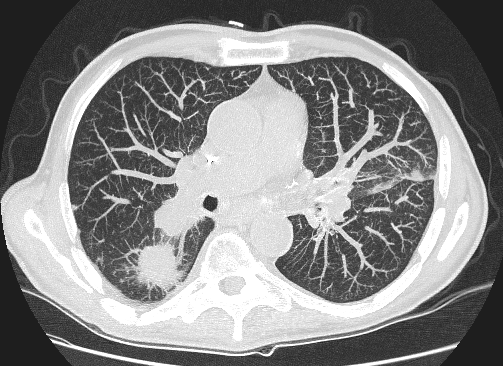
Thoracic CT, 11 mm axial MIP, lung window settings.
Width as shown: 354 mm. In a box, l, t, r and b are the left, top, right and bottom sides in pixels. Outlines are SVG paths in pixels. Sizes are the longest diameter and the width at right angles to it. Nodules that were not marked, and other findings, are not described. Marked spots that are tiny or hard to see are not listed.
Description: At least three lesions are seen on this projection. (1) 6 x 4 mm nodule in the right mid lung, within l=72, t=205, r=79, b=211. (2) Solid mass, 40 x 35 mm, in the mid zone of the right lung, posterior, outline M172 244L154 243L139 251L137 265L130 269L139 284L170 290L186 272L178 269L182 257L174 255Z. (3) Solid nodule, 26 x 25 mm, in the right mid zone, posteriorly, outline M163 204L159 207L155 213V228L162 230L169 236H174L177 238L186 227L188 223V217L176 204Z.
Impression: Multiple pulmonary lesions in the right lung, up to 40 mm here.